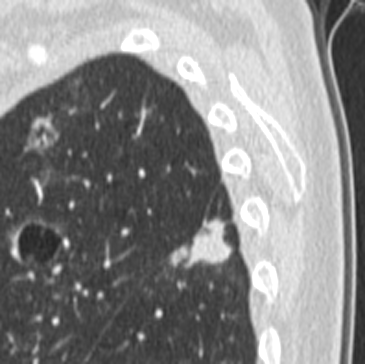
CT of the lungs, enlarged sagittal reconstruction, lung window settings.
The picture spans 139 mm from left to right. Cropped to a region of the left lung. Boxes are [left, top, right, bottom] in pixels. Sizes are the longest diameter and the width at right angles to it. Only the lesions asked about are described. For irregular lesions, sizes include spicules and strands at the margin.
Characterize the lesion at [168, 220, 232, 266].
Irregularly shaped solid nodule in the left lung, about 27 by 16 mm. It is of uniform soft-tissue density and hides the vessels within it.